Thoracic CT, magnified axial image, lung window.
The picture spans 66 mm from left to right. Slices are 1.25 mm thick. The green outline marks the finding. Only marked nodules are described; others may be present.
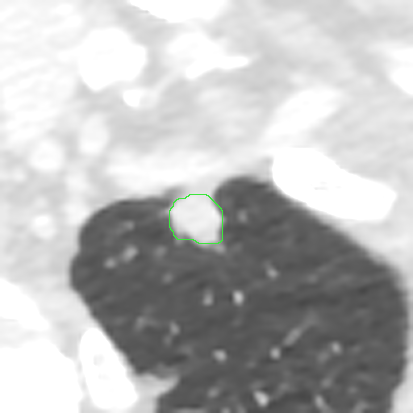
This slice shows a solid nodule of about 0.9 x 0.8 cm in the lung, peripheral. It is dense throughout, with no ground-glass part.